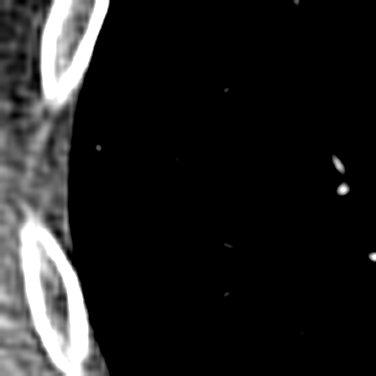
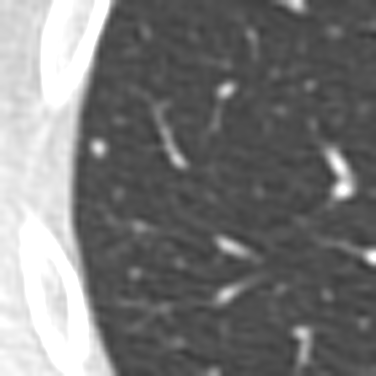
Chest CT, multiplanar views of a nodule.
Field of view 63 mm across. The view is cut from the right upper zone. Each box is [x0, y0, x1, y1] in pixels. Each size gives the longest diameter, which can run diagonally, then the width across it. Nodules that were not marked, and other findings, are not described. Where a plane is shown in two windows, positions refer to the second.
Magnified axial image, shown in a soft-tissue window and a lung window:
This slice shows a nodule of about 0.4 x 0.4 cm in the upper zone of the right lung. It lies within [86, 140, 106, 160].
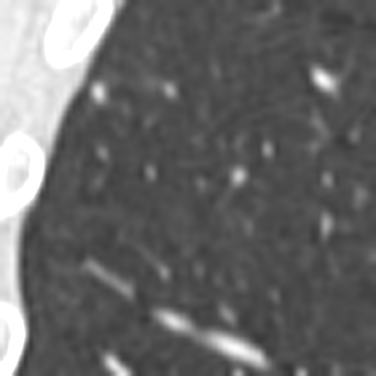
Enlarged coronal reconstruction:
A nodule is seen in the right upper lung; it measures about 0.3 x 0.3 cm on this plane. It lies within [90, 84, 106, 100].
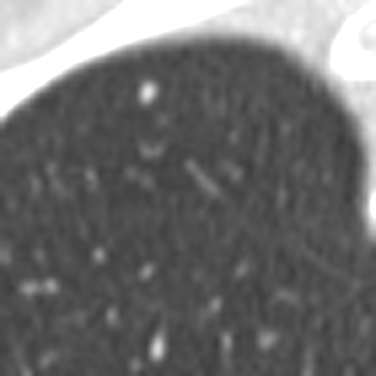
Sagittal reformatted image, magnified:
There is a nodule in the right upper lung, measuring about 0.4 x 0.4 cm. Position: [140, 84, 159, 100].
IMPRESSION: Nodule in the right upper zone. It measures 0.4 x 0.4 cm on its widest slice and 3 mm from top to bottom, volume about 30 mm³.